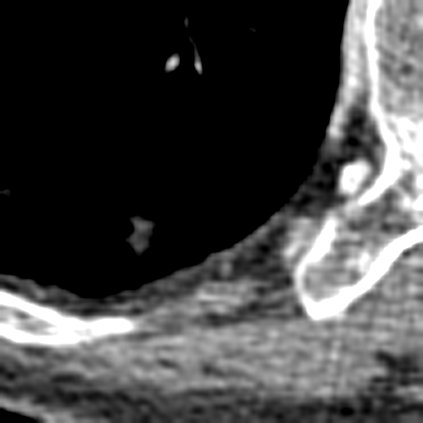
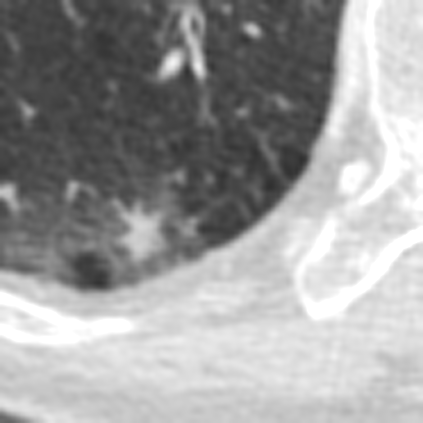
Chest CT, axial image, magnified, mediastinal window, then lung window.
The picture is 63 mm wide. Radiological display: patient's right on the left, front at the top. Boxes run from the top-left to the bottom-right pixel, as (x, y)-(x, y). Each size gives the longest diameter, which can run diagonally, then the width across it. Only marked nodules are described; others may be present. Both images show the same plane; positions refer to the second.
On this image: A nodule is seen in the lung; it measures about 0.7 x 0.5 cm on this slice. Its bounding box is (124, 214)-(158, 258).
Conclusion: Nodule in the lung, 0.6 cm in average diameter.